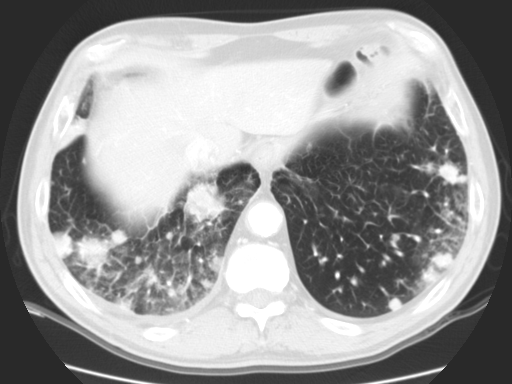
Chest CT with intravenous contrast, transverse slice, lung window.
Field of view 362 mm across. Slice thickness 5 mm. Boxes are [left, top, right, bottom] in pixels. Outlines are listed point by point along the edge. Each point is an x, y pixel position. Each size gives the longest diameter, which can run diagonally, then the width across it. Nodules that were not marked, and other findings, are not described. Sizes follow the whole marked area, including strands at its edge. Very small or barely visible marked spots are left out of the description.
At least nine lesions are seen on this slice. (1) Solid lung nodule, 20 x 12 mm, in the right basal zone, posteriorly, outline 55,232 52,234 53,240 61,254 66,257 72,252 73,243 66,234 62,232. (2) 39 x 29 mm group of merging nodules or irregular mass in the basal zone of the right lung, posteriorly, outline 127,236 125,232 119,230 111,235 110,240 83,237 75,244 77,258 93,266 99,274 102,266 108,262 106,252 113,245 125,241. (3) Mass, 31 x 29 mm, in the basal zone of the right lung, outline 214,184 205,182 191,188 184,211 186,218 190,217 201,222 206,219 213,219 224,211 226,205. (4) 9 x 6 mm lung nodule in the basal zone of the right lung, posteriorly, within [201, 279, 212, 288]. (5) 12 x 10 mm lung nodule in the right basal zone, posteriorly, outline 222,257 214,257 209,262 210,267 217,272 221,268 223,260. (6) Lung nodule, 10 x 9 mm, in the basal zone of the left lung, posteriorly, against the costal pleura, within [389, 298, 402, 310]. (7) 8 x 6 mm lung nodule in the left basal lung, close to the pleura, within [428, 164, 436, 174]. (8) Solid lesion, 29 x 15 mm, in the basal zone of the left lung, outline 454,251 449,249 436,250 422,269 424,279 428,282 432,282 438,278 439,274 433,268 432,264 433,263 439,270 444,271 453,261. (9) 21 x 15 mm lung nodule in the basal zone of the left lung, peripheral, outline 440,170 440,177 451,184 464,182 467,180 467,175 458,175 457,167 450,162 445,162.